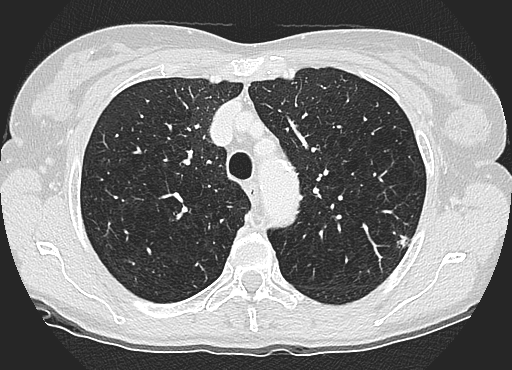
CT of the chest, an overview slice, then enlarged views.
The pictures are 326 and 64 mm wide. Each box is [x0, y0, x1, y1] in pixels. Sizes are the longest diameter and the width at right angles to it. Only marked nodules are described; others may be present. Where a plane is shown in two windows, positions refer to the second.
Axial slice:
A solid nodule is seen in the upper zone of the left lung, posteriorly, against the costal pleura; it measures about 6 mm on this slice. It lies within [400, 237, 408, 246].
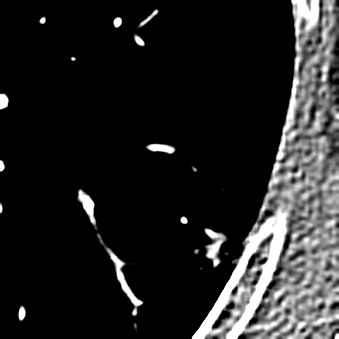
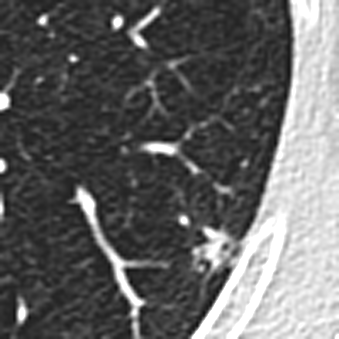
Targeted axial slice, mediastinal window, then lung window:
A solid nodule is seen in the lung, in contact with the chest wall pleura; it measures about 6 mm on this slice. Its bounding box is [204, 234, 233, 267].
IMPRESSION: Solid nodule in the left upper lung, up to 6 mm on these images.